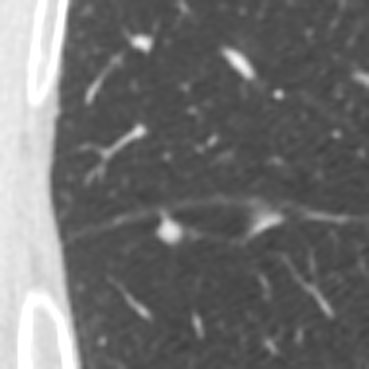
CT of the lungs, targeted axial slice, lung window.
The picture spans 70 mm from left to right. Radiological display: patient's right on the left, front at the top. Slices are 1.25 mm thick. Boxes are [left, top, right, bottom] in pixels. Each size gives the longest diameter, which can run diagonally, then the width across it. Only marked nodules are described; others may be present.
A nodule is seen in the lung, away from the chest wall; it measures about 0.6 x 0.5 cm on this slice. Its bounding box is [155, 220, 183, 249].